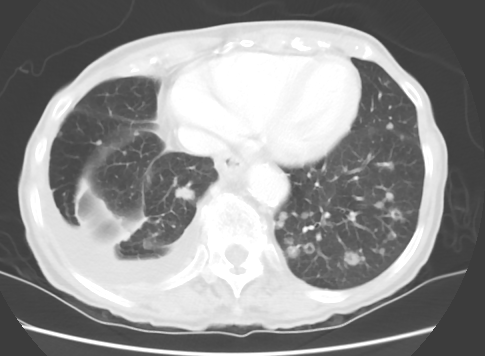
CT of the chest, contrast-enhanced, six axial slices from top to bottom, lung window (level -600, width 1600 HU).
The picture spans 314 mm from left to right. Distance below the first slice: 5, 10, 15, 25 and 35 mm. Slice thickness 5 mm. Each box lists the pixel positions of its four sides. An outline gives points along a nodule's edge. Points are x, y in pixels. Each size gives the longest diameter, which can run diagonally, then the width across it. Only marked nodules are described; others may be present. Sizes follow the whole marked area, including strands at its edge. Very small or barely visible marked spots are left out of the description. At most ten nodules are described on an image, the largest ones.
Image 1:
Numerous pulmonary nodules are seen on this slice. (1) Nodule, 1.4 x 0.6 cm, in the left lower lung, within left=276, top=212, right=289, bottom=230. (2) 0.8 x 0.6 cm nodule, posteriorly, within left=284, top=237, right=295, bottom=244. (3) 1.1 x 0.9 cm nodule, posteriorly, outline (286, 247) (286, 254) (292, 259) (298, 258) (302, 253) (297, 246) (290, 246) (288, 248). (4) 1.0 x 0.5 cm solid nodule in the basal zone of the left lung, posterior, within left=300, top=211, right=313, bottom=218. (5) 0.8 x 0.7 cm nodule, posteriorly, within left=304, top=242, right=314, bottom=252. (6) Nodule, 1.6 x 1.1 cm, in the left lower zone, posterior, outline (341, 259) (346, 263) (357, 266) (363, 260) (365, 260) (365, 257) (360, 256) (355, 252) (345, 251) (343, 253) (343, 258). (7) Nodule, 0.6 x 0.6 cm, in the left lower lung, away from the chest wall, within left=376, top=200, right=384, bottom=210. (8) Nodule, 1.1 x 0.6 cm, in the lower zone of the left lung, posteriorly, subpleural, within left=382, top=230, right=394, bottom=243. (9) 0.6 x 0.6 cm nodule in the lower zone of the left lung, within left=385, top=160, right=394, bottom=170. (10) 0.9 x 0.7 cm nodule in the left lower zone, within left=390, top=207, right=401, bottom=220.
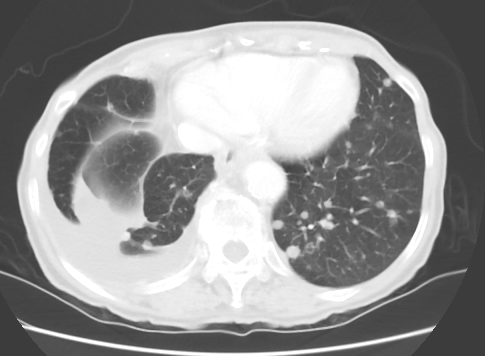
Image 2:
This slice shows many nodules. (1) 0.7 x 0.6 cm nodule in the lower zone of the left lung, within left=273, top=221, right=283, bottom=228. (2) 1.0 x 0.8 cm nodule, posterior, outline (288, 245) (284, 251) (290, 257) (296, 258) (299, 254) (297, 251) (297, 247). (3) Irregular nodule or cluster of touching nodules, 1.1 x 0.6 cm, in the left basal zone, posterior, within left=297, top=210, right=308, bottom=225. (4) Nodule, 0.8 x 0.8 cm, posteriorly, within left=304, top=242, right=316, bottom=253. (5) Solid nodule, 1.2 x 1.0 cm, in the left basal zone, posteriorly, outline (332, 214) (330, 213) (326, 216) (325, 219) (320, 220) (319, 225) (321, 229) (332, 228). (6) 0.6 x 0.5 cm nodule in the lower zone of the left lung, surrounded by aerated lung, within left=324, top=200, right=331, bottom=208. (7) Nodule, 0.8 x 0.5 cm, in the left lower zone, at (348, 144). (8) Nodule, 0.7 x 0.5 cm, in the left lower zone, away from the chest wall, within left=375, top=201, right=384, bottom=208. (9) Nodule, 0.6 x 0.5 cm, in the left lower zone, anterior, in contact with the chest wall pleura, within left=383, top=77, right=389, bottom=86. (10) Nodule, 0.7 x 0.6 cm, in the left lower lung, within left=386, top=210, right=396, bottom=218.
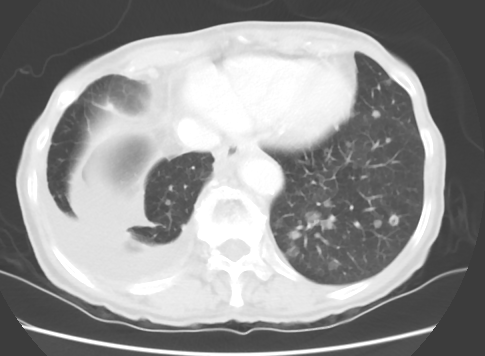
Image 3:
At least 12 nodules are seen on this slice. (1) Nodule, 0.4 x 0.4 cm, in the right basal zone, posteriorly, surrounded by aerated lung, at (168, 203). (2) 0.8 x 0.8 cm nodule, posterior, within left=288, top=244, right=299, bottom=256. (3) Solid nodule, 1.0 x 0.8 cm, in the left basal lung, posterior, within left=288, top=228, right=301, bottom=241. (4) 0.4 x 0.4 cm nodule in the lower zone of the left lung, posteriorly, away from the chest wall, at (317, 235). (5) Irregular nodule or cluster of touching nodules, 2.0 x 1.2 cm, in the left basal lung, posterior, outline (306, 215) (308, 221) (316, 221) (324, 231) (334, 228) (332, 223) (335, 221) (335, 217) (333, 215) (327, 220) (322, 221) (319, 220) (321, 214) (317, 211) (310, 211). (6) 0.6 x 0.6 cm nodule in the left lower lung, away from the chest wall, within left=324, top=198, right=333, bottom=207. (7) Nodule, 0.6 x 0.6 cm, in the lower zone of the left lung, anterior, away from the chest wall, within left=373, top=110, right=381, bottom=118. (8) 0.6 x 0.5 cm nodule in the lower zone of the left lung, posterior, surrounded by aerated lung, within left=374, top=221, right=382, bottom=228. (9) 0.4 x 0.4 cm nodule in the left lower lung, surrounded by aerated lung, at (388, 140). (10) 0.8 x 0.6 cm nodule in the left lower lung, within left=389, top=214, right=398, bottom=225.
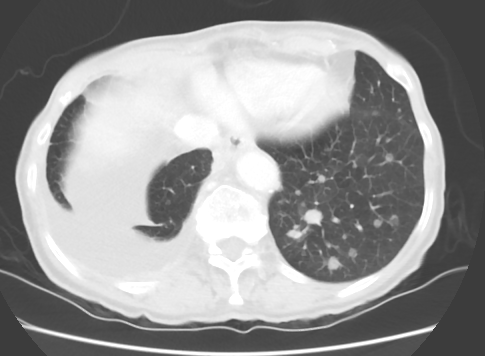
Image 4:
At least 11 nodules are seen on this slice. (1) Cluster of touching nodules or irregular nodule, 1.0 x 0.9 cm, in the left basal lung, posterior, outline (297, 224) (293, 225) (293, 229) (286, 233) (287, 236) (293, 238) (300, 236) (301, 231) (299, 232) (295, 229) (298, 227). (2) Nodule, 0.4 x 0.3 cm, in the basal zone of the left lung, away from the chest wall, within left=295, top=191, right=301, bottom=195. (3) Solid nodule, 1.2 x 0.9 cm, in the left basal zone, posterior, outline (309, 212) (305, 217) (307, 223) (318, 224) (322, 220) (322, 217) (318, 211). (4) 0.5 x 0.4 cm nodule in the left basal lung, surrounded by aerated lung, within left=318, top=177, right=325, bottom=182. (5) 0.8 x 0.7 cm nodule in the left basal lung, posteriorly, subpleural, within left=327, top=257, right=337, bottom=268. (6) Nodule, 0.4 x 0.3 cm, in the basal zone of the left lung, posteriorly, away from the chest wall, at (345, 235). (7) 0.7 x 0.5 cm nodule in the left basal zone, posterior, within left=348, top=249, right=356, bottom=257. (8) Nodule, 0.4 x 0.3 cm, in the left lower zone, anterior, within left=372, top=110, right=378, bottom=114. (9) Nodule, 0.6 x 0.5 cm, in the left lower lung, posteriorly, surrounded by aerated lung, within left=374, top=219, right=381, bottom=227. (10) Nodule, 0.7 x 0.4 cm, in the left basal zone, away from the chest wall, within left=386, top=153, right=393, bottom=162.
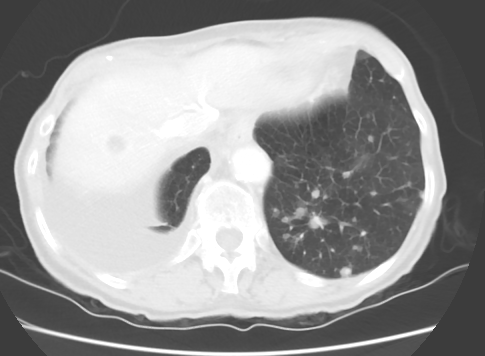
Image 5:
This slice shows many nodules. (1) 0.5 x 0.4 cm nodule in the left basal zone, within left=273, top=210, right=279, bottom=216. (2) 0.6 x 0.4 cm nodule in the basal zone of the left lung, posterior, away from the chest wall, within left=281, top=216, right=289, bottom=222. (3) Nodule, 0.5 x 0.4 cm, in the basal zone of the left lung, posteriorly, within left=284, top=233, right=290, bottom=240. (4) Solid nodule, 1.0 x 0.8 cm, in the basal zone of the left lung, posteriorly, within left=293, top=207, right=306, bottom=219. (5) 0.6 x 0.5 cm nodule in the left basal lung, away from the chest wall, within left=311, top=190, right=319, bottom=199. (6) 1.3 x 0.9 cm solid nodule in the left basal lung, posteriorly, outline (320, 216) (317, 216) (308, 222) (309, 226) (312, 229) (318, 230) (327, 224) (327, 220). (7) Nodule, 0.7 x 0.6 cm, in the basal zone of the left lung, posteriorly, abutting the pleura, within left=341, top=267, right=351, bottom=274. (8) 0.6 x 0.4 cm nodule in the left basal lung, surrounded by aerated lung, within left=343, top=171, right=351, bottom=177. (9) Nodule, 0.5 x 0.4 cm, in the left basal lung, away from the chest wall, within left=368, top=135, right=374, bottom=142. (10) 0.5 x 0.4 cm nodule in the basal zone of the left lung, at (421, 194).
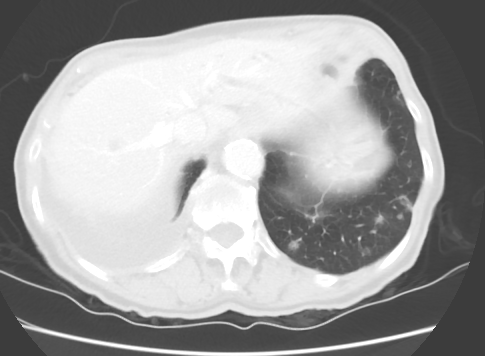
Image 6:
There are four pulmonary nodules on this slice. (1) Nodule, 0.4 x 0.3 cm, in the left basal lung, posteriorly, at (289, 231). (2) Nodule, 1.0 x 0.8 cm, in the left basal zone, posterior, close to the pleura, within left=287, top=238, right=299, bottom=250. (3) 0.8 x 0.6 cm nodule in the basal zone of the left lung, posteriorly, within left=375, top=215, right=384, bottom=225. (4) Nodule, 0.4 x 0.3 cm, in the basal zone of the left lung, posterior, peripheral, at (401, 215).
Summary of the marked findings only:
Multiple pulmonary nodules in both lungs.